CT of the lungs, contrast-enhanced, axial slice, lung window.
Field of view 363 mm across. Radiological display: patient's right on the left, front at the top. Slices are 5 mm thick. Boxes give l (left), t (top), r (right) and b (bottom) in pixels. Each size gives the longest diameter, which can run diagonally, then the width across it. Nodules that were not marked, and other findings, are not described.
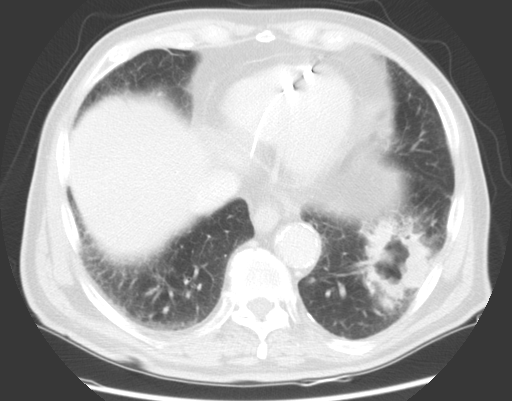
{"findings": "This slice shows a cavitating mass of about 70 by 55 mm in the left basal zone, posteriorly, in contact with the chest wall pleura.", "appearance": "There is cavitation within it.", "position": "Its bounding box is l=361, t=216, r=432, b=310."}